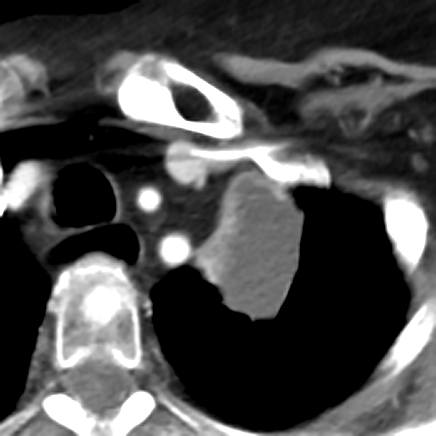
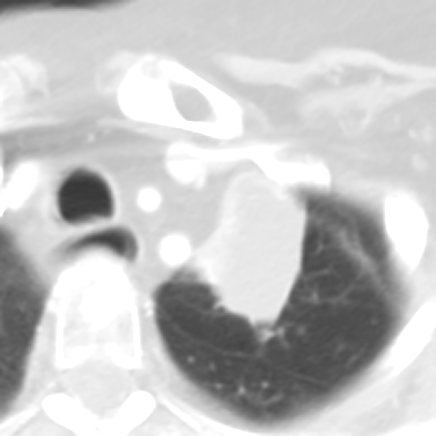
Chest CT, magnified axial slice, shown in a soft-tissue window and a lung window.
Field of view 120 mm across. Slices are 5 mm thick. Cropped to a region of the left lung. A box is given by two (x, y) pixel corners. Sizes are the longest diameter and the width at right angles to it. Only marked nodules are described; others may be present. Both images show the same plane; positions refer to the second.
- Findings: Solid mass in the left lung, about 4.2 x 3.2 cm.
- Appearance: It is dense throughout, with no ground-glass part. On the soft-tissue window it remains visible, about 30 HU.
- Position: It lies within (194, 172)-(305, 320).
- Impression: Left lung: solid mass, 4.2 cm.